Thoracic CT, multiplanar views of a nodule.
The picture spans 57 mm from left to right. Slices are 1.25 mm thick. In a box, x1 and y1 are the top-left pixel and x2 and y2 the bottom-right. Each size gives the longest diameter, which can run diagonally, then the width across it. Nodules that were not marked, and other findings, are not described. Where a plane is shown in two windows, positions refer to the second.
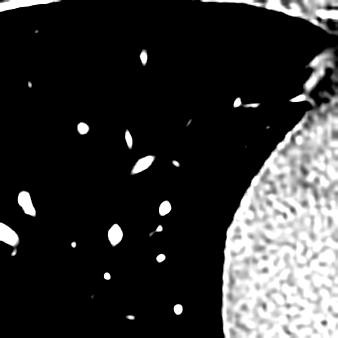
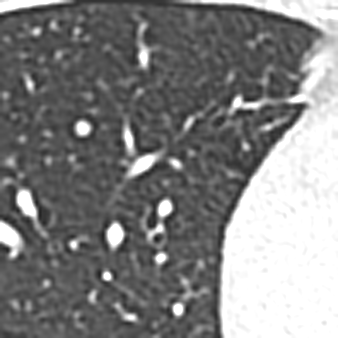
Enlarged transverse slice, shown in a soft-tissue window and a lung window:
There is a nodule in the lung, surrounded by aerated lung, measuring about 0.4 x 0.3 cm. Position: x1=75 y1=120 x2=91 y2=139.
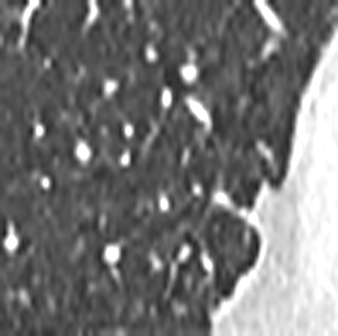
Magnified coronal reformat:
A nodule is seen in the lung; it measures about 0.4 x 0.2 cm on this plane. Location on the image: x1=77 y1=142 x2=90 y2=163.
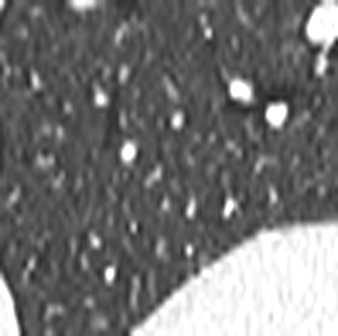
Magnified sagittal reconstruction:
This plane shows a nodule of about 0.4 x 0.3 cm in the lung. Location on the image: x1=122 y1=142 x2=137 y2=163.
Impression: Nodule in the lung. It is 0.4 x 0.3 cm at its widest and spans 4 mm craniocaudally.